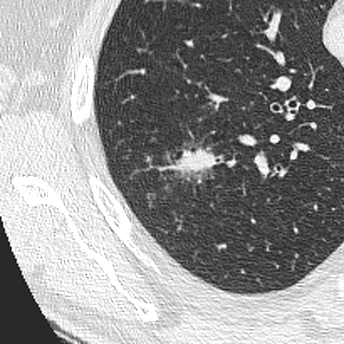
CT of the lungs, series of eight magnified axial images, cranial to caudal, lung window settings.
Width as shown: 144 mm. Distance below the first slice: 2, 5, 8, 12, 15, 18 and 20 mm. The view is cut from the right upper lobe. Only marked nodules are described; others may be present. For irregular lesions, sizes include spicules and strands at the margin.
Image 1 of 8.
Solid mass in the right upper lobe, about 20 by 13 mm. This slice passes near its upper edge.
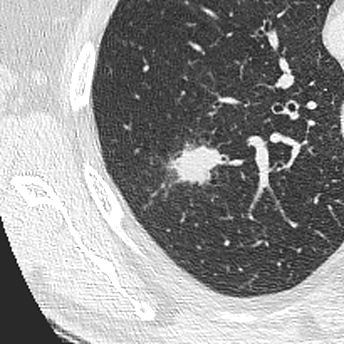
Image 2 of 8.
This slice shows a solid mass of about 21 by 15 mm in the right upper lobe.
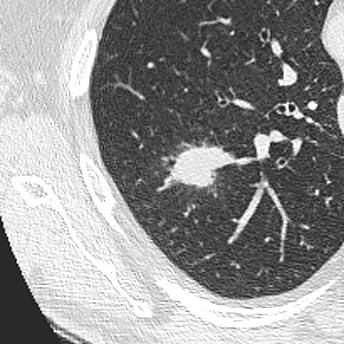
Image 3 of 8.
This slice shows a solid mass of about 30 by 18 mm in the right upper lobe. It is dense throughout, with no ground-glass part.
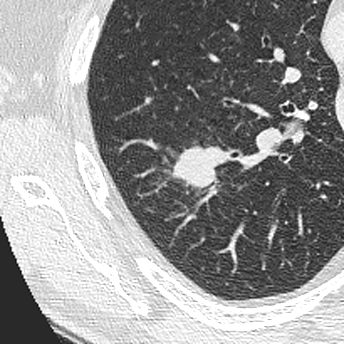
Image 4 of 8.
This slice shows a solid mass of about 25 by 18 mm in the right upper lobe.
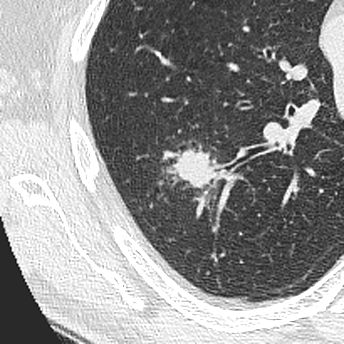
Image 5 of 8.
This slice shows a solid mass of about 25 by 15 mm in the right upper lobe.
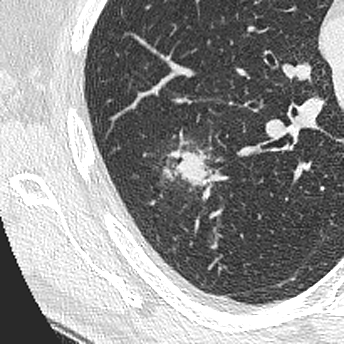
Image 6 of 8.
There is a solid mass in the right upper lobe, measuring about 23 by 15 mm.
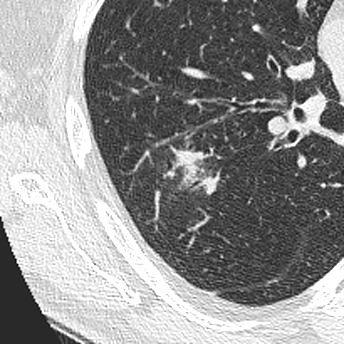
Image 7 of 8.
There is a solid mass in the right upper lobe, measuring about 26 by 18 mm.
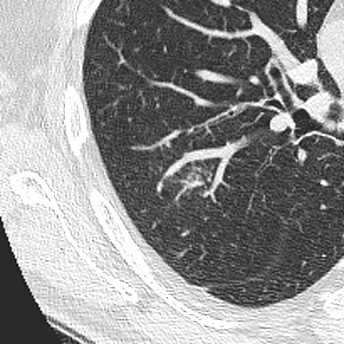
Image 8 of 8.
A solid mass is seen in the right upper lobe; it measures about 12 by 8 mm on this slice. It is larger on the slices above.
Impression: Solid mass in the right upper lobe, up to 30 mm on these images.